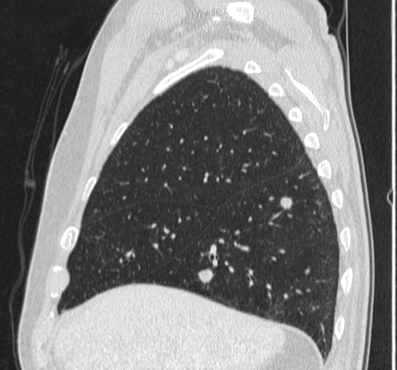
Chest CT with intravenous contrast, sagittal reconstruction, lung window (level -450, width 1500 HU).
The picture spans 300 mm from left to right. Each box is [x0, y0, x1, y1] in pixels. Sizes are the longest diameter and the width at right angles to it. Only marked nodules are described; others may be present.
- Findings: Two nodules are seen on this plane. (1) 12 by 10 mm solid nodule in the lower zone, within [199, 270, 212, 280]. (2) Solid nodule, 12 by 10 mm, in the mid zone, posteriorly, within [281, 197, 292, 209].
- Impression: Two pulmonary nodules, the largest 12 mm on this plane.